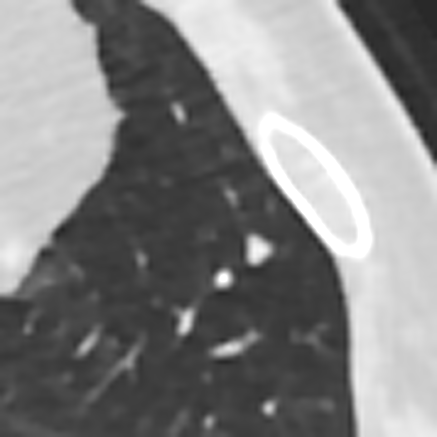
CT of the lungs, targeted transverse slice, lung window settings.
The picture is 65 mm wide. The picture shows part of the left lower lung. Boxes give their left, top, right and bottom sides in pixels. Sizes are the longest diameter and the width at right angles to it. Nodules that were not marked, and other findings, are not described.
FINDINGS: This slice shows a nodule of about 0.4 x 0.3 cm in the left lower lung. Its bounding box is left=250, top=241, right=274, bottom=269.